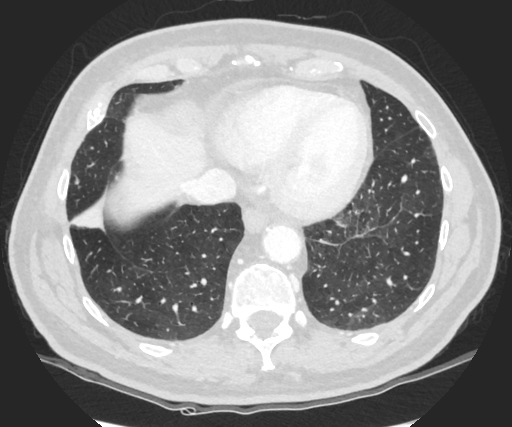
Chest CT with intravenous contrast, whole-chest slice followed by magnified views.
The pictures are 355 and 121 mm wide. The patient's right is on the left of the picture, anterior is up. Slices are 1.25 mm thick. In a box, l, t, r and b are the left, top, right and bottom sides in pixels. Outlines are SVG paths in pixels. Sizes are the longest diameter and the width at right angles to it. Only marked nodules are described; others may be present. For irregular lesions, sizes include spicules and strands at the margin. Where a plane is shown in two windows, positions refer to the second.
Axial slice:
There is a group of merging nodules or irregular mass in the right lower lobe, measuring about 32 x 21 mm. Its outline runs through M105 192L92 206L73 218L70 222H75L82 225H89L104 230L103 201Z.
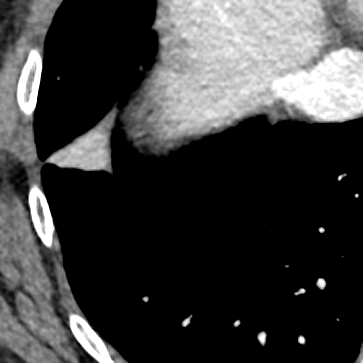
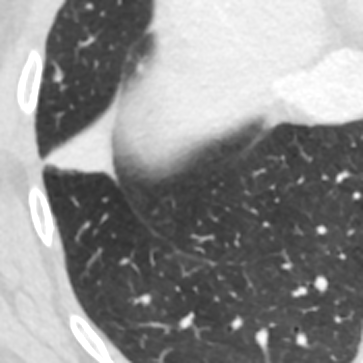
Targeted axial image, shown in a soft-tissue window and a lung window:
A group of merging nodules or irregular mass is seen in the lung; it measures about 32 x 21 mm on this slice. It is of uniform soft-tissue density and hides the vessels within it. On the soft-tissue window it remains visible, about 110 HU. Location on the image: l=44, t=99, r=117, b=177.
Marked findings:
Solid lesion in the right lower lobe, up to 32 mm on these images.